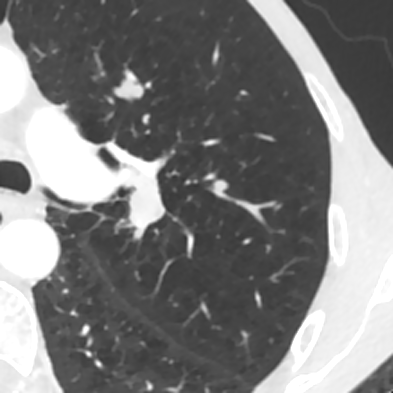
CT of the chest, series of five magnified axial images, cranial to caudal, lung window.
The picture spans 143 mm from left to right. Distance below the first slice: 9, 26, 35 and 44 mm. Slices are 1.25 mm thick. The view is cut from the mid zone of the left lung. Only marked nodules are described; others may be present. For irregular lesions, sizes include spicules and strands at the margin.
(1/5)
This slice shows a solid lung nodule of about 2.3 x 1.6 cm in the left mid lung.
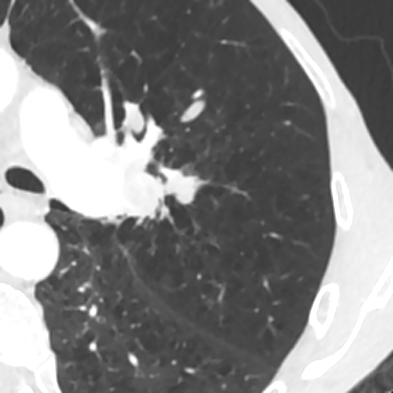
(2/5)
Solid mass in the left mid zone, about 3.0 x 2.3 cm.
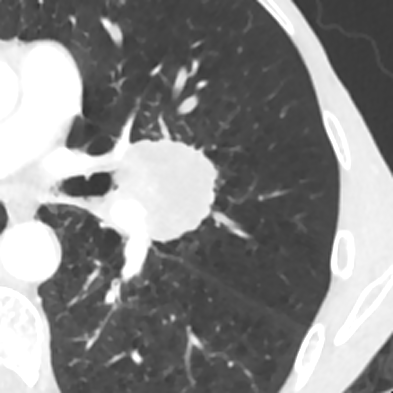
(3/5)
There is a solid mass in the left mid zone, measuring about 4.0 x 3.8 cm. It is dense throughout, with no ground-glass part.
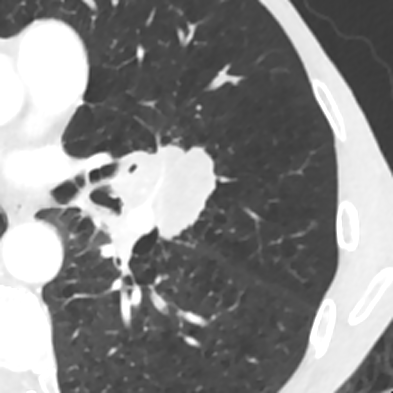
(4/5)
A solid mass is seen in the left mid lung; it measures about 3.9 x 3.5 cm on this slice.
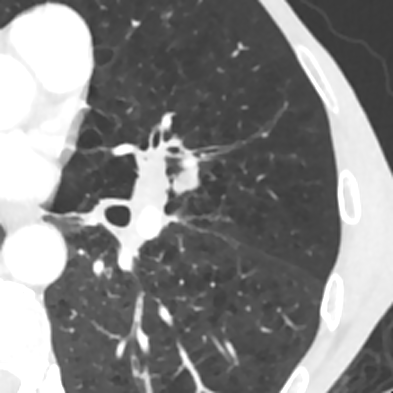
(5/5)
Solid mass in the left mid zone, about 3.0 x 2.9 cm.
IMPRESSION: Solid mass in the left mid lung, up to 4.0 cm on these images. A lung mass over 3 cm is treated as cancer until proven otherwise and usually needs PET/CT and tissue sampling.